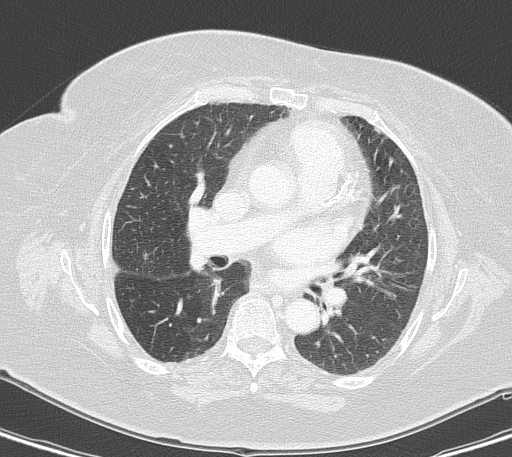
Chest CT, axial slice, lung window (level -600, width 1600 HU).
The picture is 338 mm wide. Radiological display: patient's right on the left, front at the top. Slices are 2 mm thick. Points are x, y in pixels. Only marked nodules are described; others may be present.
Description: This slice shows a solid nodule of about 0.5 x 0.4 cm in the right mid lung. This slice passes near its upper edge. Position: (145, 258).